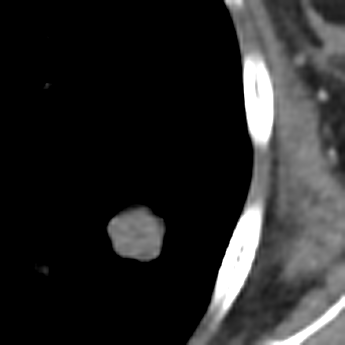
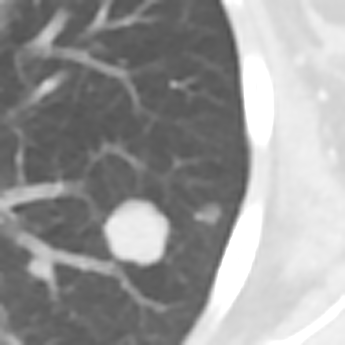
CT of the chest, axial image, magnified, mediastinal window, then lung window.
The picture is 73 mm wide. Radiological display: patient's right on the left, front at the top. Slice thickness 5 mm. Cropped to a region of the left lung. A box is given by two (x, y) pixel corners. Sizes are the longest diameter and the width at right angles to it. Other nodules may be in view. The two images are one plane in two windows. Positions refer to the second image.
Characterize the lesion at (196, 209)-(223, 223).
Nodule in the left lung, about 0.6 x 0.3 cm.
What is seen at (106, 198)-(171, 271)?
Solid nodule in the left lung, about 1.6 x 1.5 cm. It is of uniform soft-tissue density and hides the vessels within it.